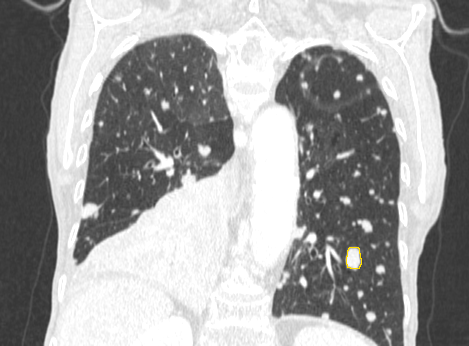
Thoracic CT, contrast-enhanced, coronal reconstruction, lung window.
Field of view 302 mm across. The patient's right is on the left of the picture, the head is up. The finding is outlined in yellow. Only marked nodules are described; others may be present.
FINDINGS: This plane shows a solid pulmonary nodule of about 14 x 10 mm in the left lower lobe.
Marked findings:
Left lower lobe: solid pulmonary nodule, 14 mm.